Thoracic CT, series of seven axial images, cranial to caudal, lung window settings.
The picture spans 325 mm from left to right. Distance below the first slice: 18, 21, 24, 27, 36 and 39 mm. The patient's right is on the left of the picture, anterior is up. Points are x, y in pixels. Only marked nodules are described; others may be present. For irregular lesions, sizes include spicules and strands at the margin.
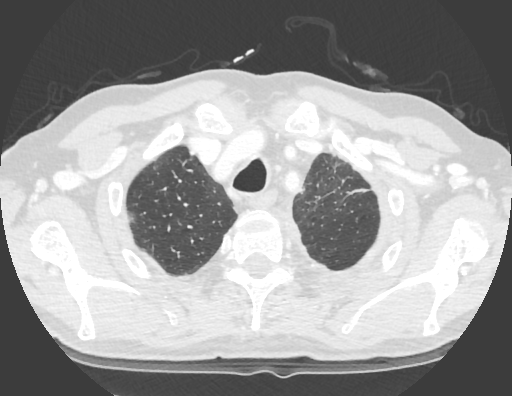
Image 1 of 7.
No nodule is marked on this slice.
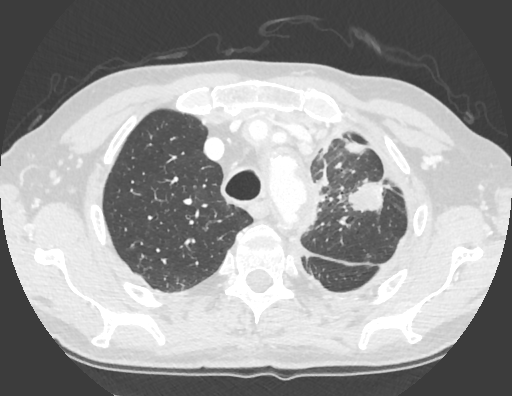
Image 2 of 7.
Solid mass in the left upper lobe, about 27 by 20 mm. It lies at (370, 196).
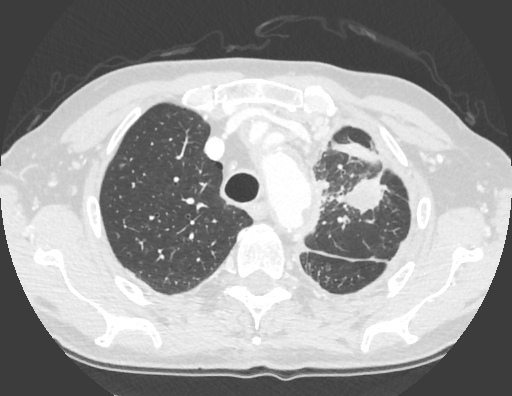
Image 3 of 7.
The mass measures about 31 by 18 mm here. It is dense throughout, with no ground-glass part. It lies at (366, 195).
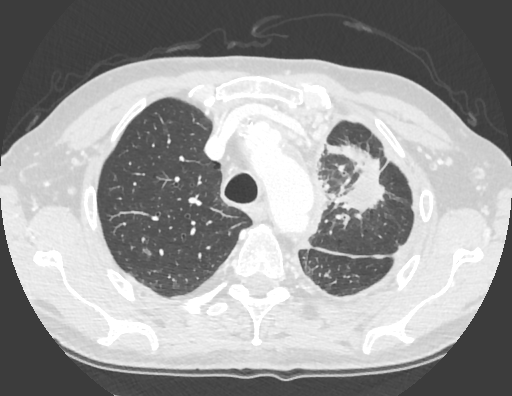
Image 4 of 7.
At this level it is about 35 by 21 mm. Position: (367, 192).
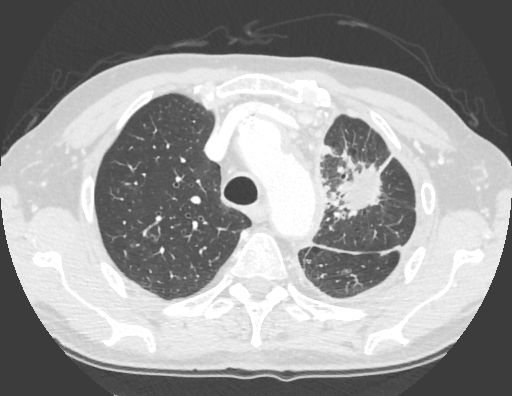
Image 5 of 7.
About 33 by 27 mm here. Position: (365, 192).
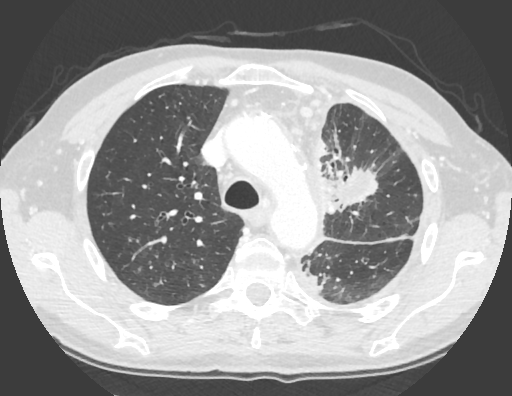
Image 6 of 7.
About 28 by 20 mm here. It lies at (360, 185).
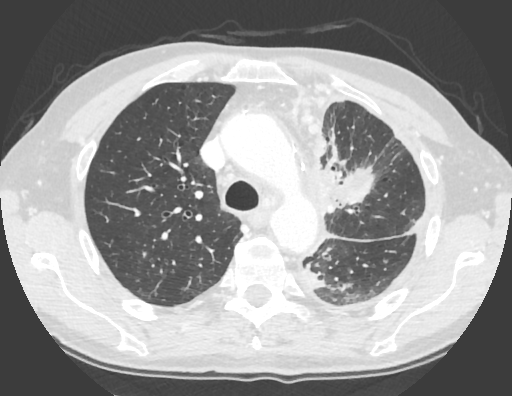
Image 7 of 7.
The mass measures about 30 by 18 mm here. It lies at (356, 186).
Summary: Solid mass in the left upper lobe, up to 35 mm on these images.